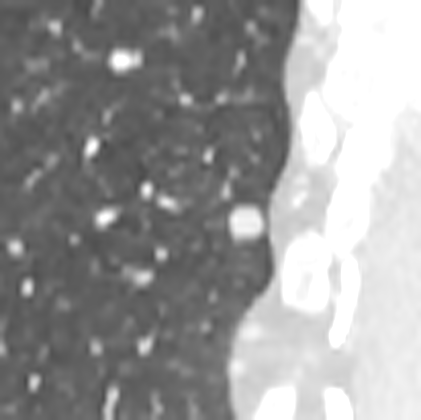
CT of the chest, enlarged coronal reformatted image, lung window.
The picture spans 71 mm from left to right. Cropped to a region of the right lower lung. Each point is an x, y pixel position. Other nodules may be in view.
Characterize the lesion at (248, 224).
Nodule in the right lower lung, about 7 mm.